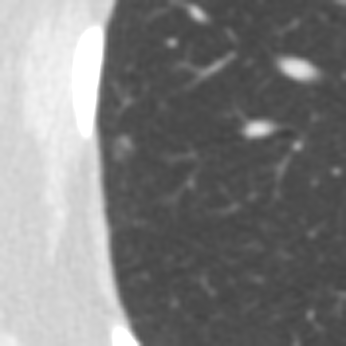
CT of the lungs, enlarged axial image, lung window.
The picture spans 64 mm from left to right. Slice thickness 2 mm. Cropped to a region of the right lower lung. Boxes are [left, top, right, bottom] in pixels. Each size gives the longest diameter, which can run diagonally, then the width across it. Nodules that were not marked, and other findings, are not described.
FINDINGS: A nodule is seen in the right lower zone; it measures about 5 mm on this slice. Position: [118, 138, 135, 164].